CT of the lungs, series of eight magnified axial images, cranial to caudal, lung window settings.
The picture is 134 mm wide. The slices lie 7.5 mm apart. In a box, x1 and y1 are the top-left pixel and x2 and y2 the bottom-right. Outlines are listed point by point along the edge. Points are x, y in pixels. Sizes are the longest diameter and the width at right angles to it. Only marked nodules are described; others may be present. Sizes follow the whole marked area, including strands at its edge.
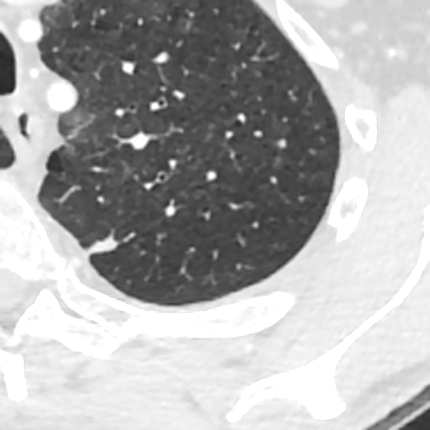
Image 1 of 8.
This slice shows a solid nodule of about 23 x 14 mm in the lung. Outline: 50,218 66,252 80,266 95,275 87,259 95,253 112,250 114,242 103,240 89,249 82,249 65,227.
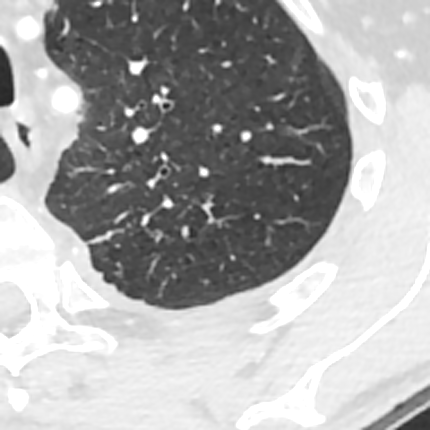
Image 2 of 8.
Band-like opacity in the lung, about 37 x 6 mm. Its edge follows 52,220 72,260 98,286 119,298 136,302 122,296 102,280 92,268 80,242 63,225.
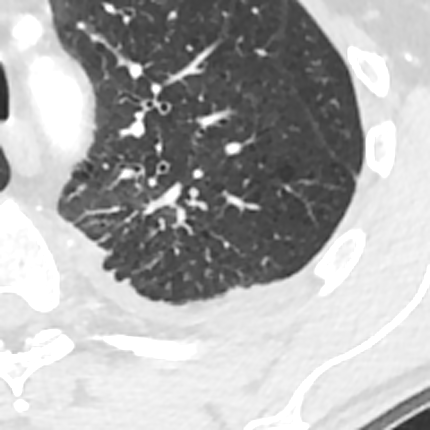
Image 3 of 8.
This slice shows an elongated, band-like lesion of about 58 x 19 mm in the lung. Its edge follows 82,236 84,270 111,295 162,323 194,323 260,292 231,290 193,306 159,306 139,299 127,281 118,285 112,273 105,274 101,268 104,255.
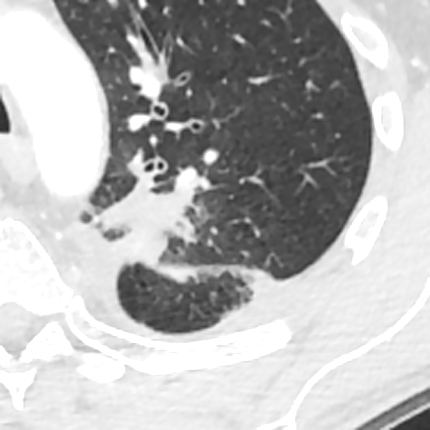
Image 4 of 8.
There are two pulmonary lesions on this slice. (1) 49 x 42 mm solid mass, within x1=66 y1=181 x2=198 y2=323. (2) 30 x 14 mm solid nodule, outline 301,276 277,283 263,274 245,272 251,277 255,290 253,298 221,327 236,325 277,304 296,288.
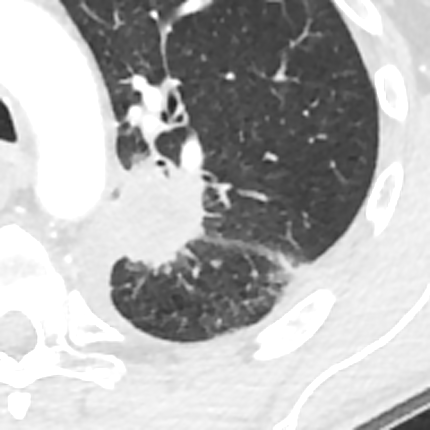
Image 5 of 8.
This slice shows a solid mass of about 56 x 37 mm in the lung. Location on the image: x1=81 y1=150 x2=203 y2=327.
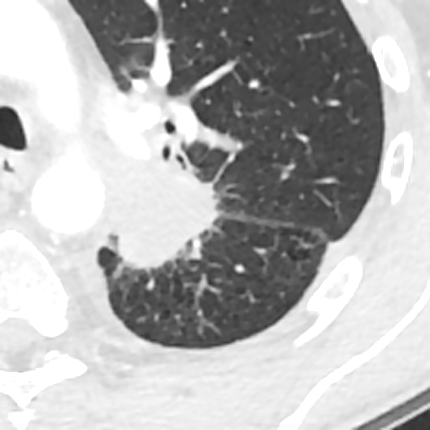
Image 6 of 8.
Solid mass in the lung, about 53 x 36 mm. Location on the image: x1=86 y1=158 x2=214 y2=320.
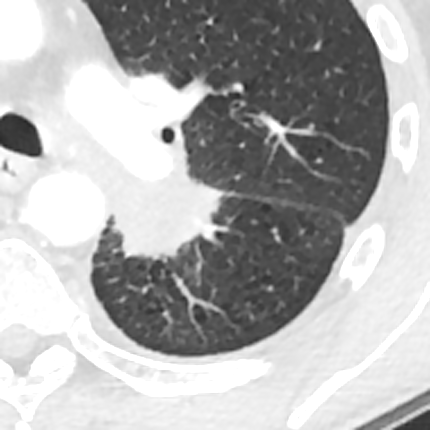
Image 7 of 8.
A solid mass is seen in the lung; it measures about 39 x 34 mm on this slice. Location on the image: x1=111 y1=143 x2=221 y2=259.
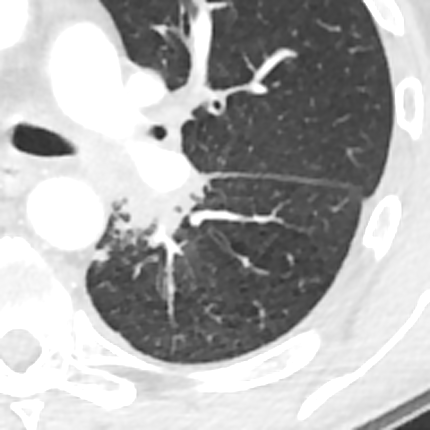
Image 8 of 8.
Solid mass in the lung, about 32 x 22 mm. Its bounding box is x1=115 y1=172 x2=207 y2=237.
Conclusion: These slices show multiple lesions.